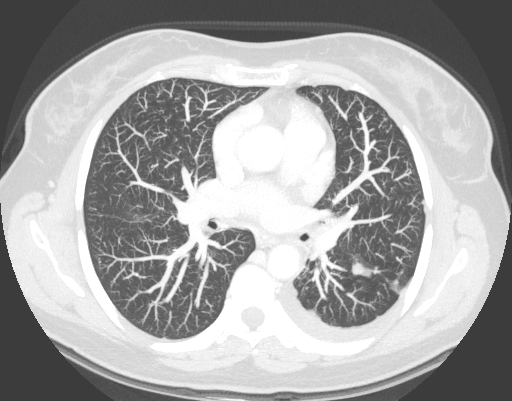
CT of the lungs with intravenous contrast, axial MIP over 9 mm, lung window (level -600, width 1600 HU).
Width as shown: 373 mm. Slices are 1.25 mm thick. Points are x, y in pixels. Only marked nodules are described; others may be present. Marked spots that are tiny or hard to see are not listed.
On this image: This projection shows at least two nodules. (1) Solid nodule, 11 x 10 mm, in the mid zone of the left lung, posterior, at (358, 270). (2) Nodule, 6 mm, in the left mid lung, posteriorly, at (395, 282).
Impression: Multiple pulmonary nodules in the left lung, up to 11 mm here.